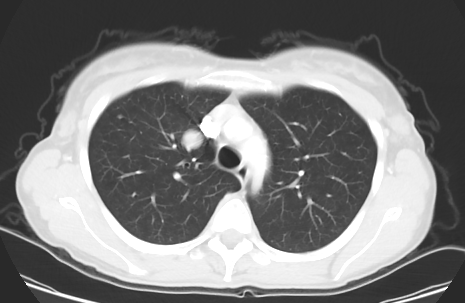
CT of the chest, contrast-enhanced, axial slice, lung window settings.
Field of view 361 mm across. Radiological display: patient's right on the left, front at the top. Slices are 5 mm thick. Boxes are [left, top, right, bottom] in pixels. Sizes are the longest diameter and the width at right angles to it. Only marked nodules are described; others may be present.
Rounded solid nodule in the right upper lobe, abutting the mediastinal or hilar structures, about 18 x 18 mm. It is of uniform soft-tissue density and hides the vessels within it. It lies within [181, 129, 204, 152].